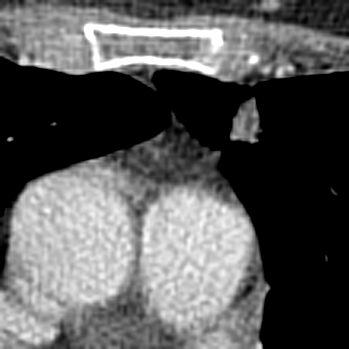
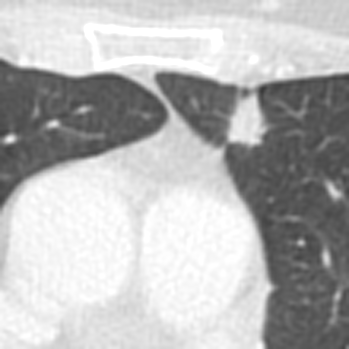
Thoracic CT, axial slice, magnified, mediastinal window, then lung window.
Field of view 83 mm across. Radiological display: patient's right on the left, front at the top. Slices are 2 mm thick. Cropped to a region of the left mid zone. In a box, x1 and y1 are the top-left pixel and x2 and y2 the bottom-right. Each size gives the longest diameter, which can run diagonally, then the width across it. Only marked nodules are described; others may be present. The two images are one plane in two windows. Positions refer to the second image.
A solid pulmonary nodule is seen in the left mid lung; it measures about 14 x 11 mm on this slice. Its bounding box is x1=222 y1=92 x2=269 y2=148.